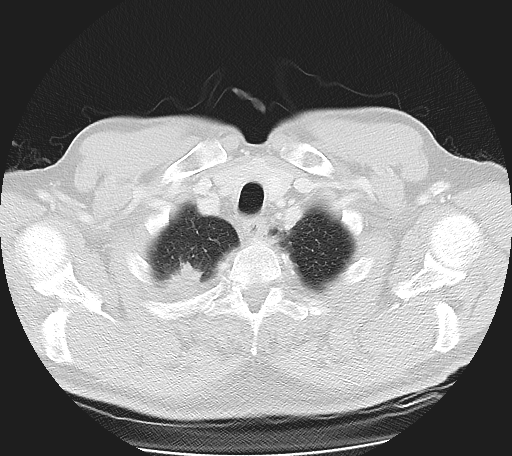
CT of the lungs, four axial slices from top to bottom, lung window (level -450, width 1500 HU).
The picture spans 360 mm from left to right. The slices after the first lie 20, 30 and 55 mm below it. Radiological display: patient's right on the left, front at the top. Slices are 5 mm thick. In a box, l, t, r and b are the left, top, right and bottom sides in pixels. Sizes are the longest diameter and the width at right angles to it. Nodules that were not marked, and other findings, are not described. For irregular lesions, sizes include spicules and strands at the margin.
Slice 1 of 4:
There is a solid mass in the right upper lobe, measuring about 28 x 18 mm. It lies within l=164, t=261, r=202, b=285.
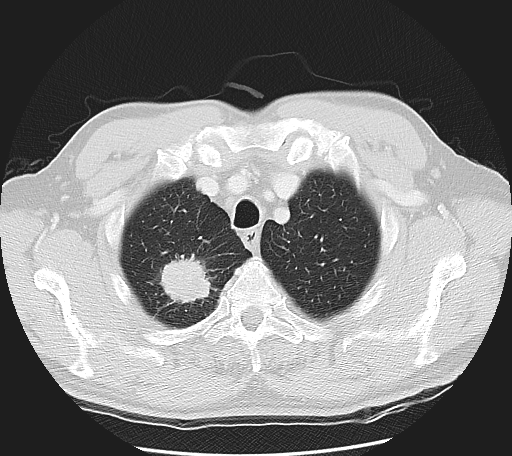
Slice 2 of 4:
At this level it is about 39 x 34 mm. Location on the image: l=159, t=256, r=213, b=303.
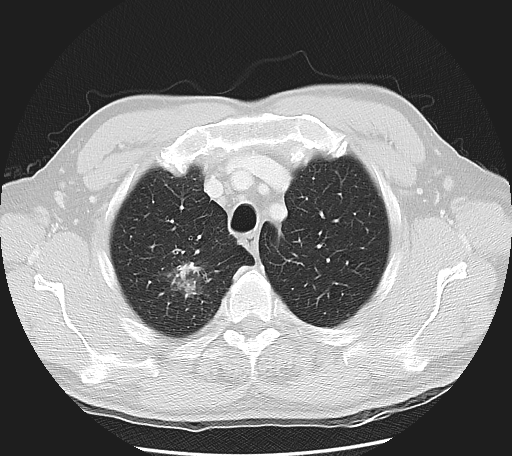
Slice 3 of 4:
At this level it is about 24 x 19 mm. Position: l=169, t=266, r=198, b=294.
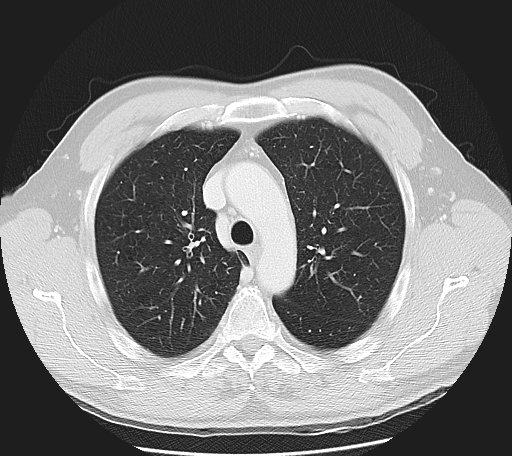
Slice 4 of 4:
No marked nodule on this slice.
IMPRESSION: Solid mass in the right upper lobe, up to 39 mm on these images.